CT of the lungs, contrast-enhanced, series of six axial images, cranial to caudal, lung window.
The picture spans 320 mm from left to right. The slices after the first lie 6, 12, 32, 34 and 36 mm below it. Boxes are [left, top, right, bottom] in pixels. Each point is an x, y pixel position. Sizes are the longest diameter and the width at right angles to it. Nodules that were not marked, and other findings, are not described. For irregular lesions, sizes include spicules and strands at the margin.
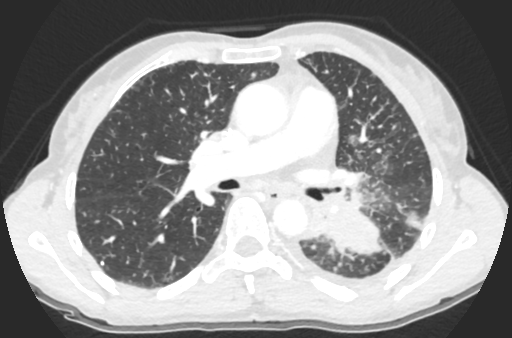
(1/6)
At least two lesions are seen on this slice. (1) Nodule, 0.4 x 0.4 cm, anteriorly, close to the pleura, at (254, 74). (2) 5.2 x 4.4 cm irregular mass or group of merging nodules in the left lung, posterior, within [301, 190, 381, 256].
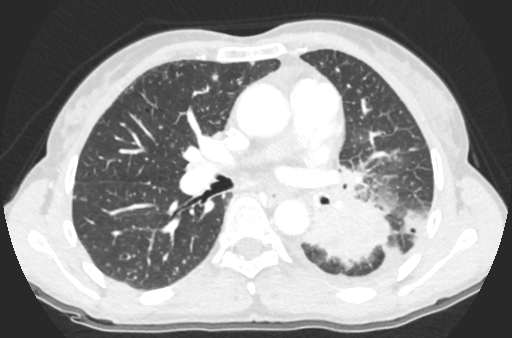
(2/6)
At least two lesions are seen on this slice. (1) 0.4 x 0.4 cm nodule in the right mid lung, anterior, close to the pleura, at (215, 78). (2) Group of merging nodules or irregular mass, 6.8 x 5.3 cm, in the left lung, posterior, within [303, 187, 411, 275].
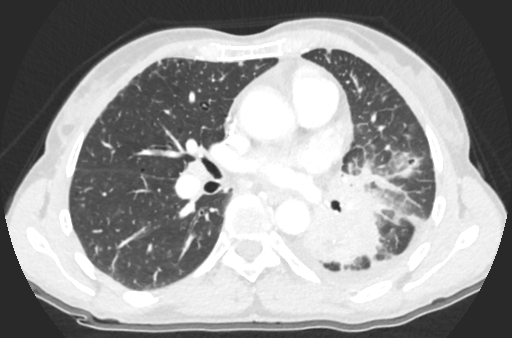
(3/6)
At least three lesions are seen on this slice. (1) Nodule, 0.3 x 0.3 cm, in the mid zone of the right lung, close to the pleura, at (104, 129). (2) 0.3 x 0.3 cm nodule, anterior, at (240, 63). (3) Irregular mass or group of merging nodules, 8.0 x 7.4 cm, in the left lung, posterior, within [306, 161, 429, 287].
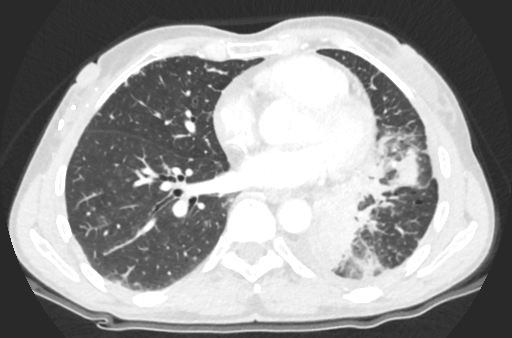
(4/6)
This slice shows at least two lesions. (1) 0.3 x 0.2 cm nodule in the right lung, surrounded by aerated lung, at (94, 209). (2) 9.2 x 5.5 cm group of merging nodules or irregular mass in the left lung, posteriorly, within [308, 136, 418, 278].
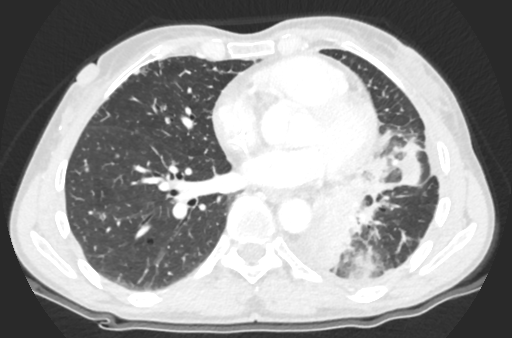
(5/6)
This slice shows at least three lesions. (1) 0.3 x 0.3 cm nodule in the right lower zone, at (86, 170). (2) 0.5 x 0.4 cm nodule in the right lower lung, away from the chest wall, within [100, 213, 106, 221]. (3) Group of merging nodules or irregular mass, 10.1 x 4.5 cm, in the left lung, posterior, within [292, 131, 421, 275].
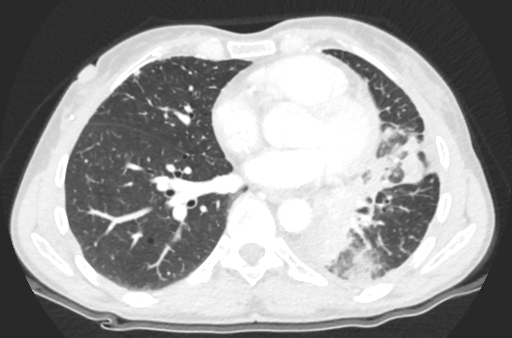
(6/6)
At least three lesions are seen on this slice. (1) Nodule, 0.3 x 0.3 cm, in the lower zone of the right lung, posteriorly, at (112, 257). (2) 9.8 x 4.8 cm group of merging nodules or irregular mass in the left lung, posterior, within [299, 128, 424, 269]. (3) Irregular nodule or cluster of touching nodules, 2.9 x 1.9 cm, in the left lung, posteriorly, within [343, 241, 377, 282].
IMPRESSION: These slices show multiple lesions in both lungs.